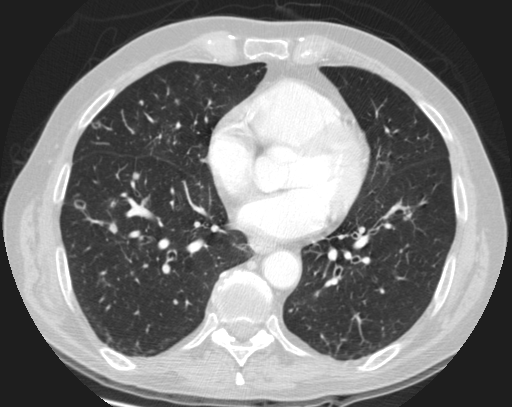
Chest CT with intravenous contrast, axial image, lung window (level -450, width 1500 HU).
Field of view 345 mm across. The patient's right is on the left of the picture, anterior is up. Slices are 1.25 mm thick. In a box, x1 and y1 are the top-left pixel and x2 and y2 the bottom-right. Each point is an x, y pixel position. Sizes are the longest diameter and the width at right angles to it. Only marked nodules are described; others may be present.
Findings: Four nodules are seen on this slice. (1) 0.9 x 0.8 cm nodule in the right lower zone, surrounded by aerated lung, within x1=107 y1=222 x2=117 y2=234. (2) Nodule, 0.6 x 0.5 cm, in the right lower lung, surrounded by aerated lung, within x1=132 y1=171 x2=139 y2=180. (3) Nodule, 0.3 x 0.2 cm, in the right lower zone, anteriorly, at (140, 103). (4) Nodule, 0.3 x 0.3 cm, in the lower zone of the right lung, posteriorly, at (174, 302).
IMPRESSION: Four pulmonary nodules in the right lung, the largest 0.9 cm on this slice.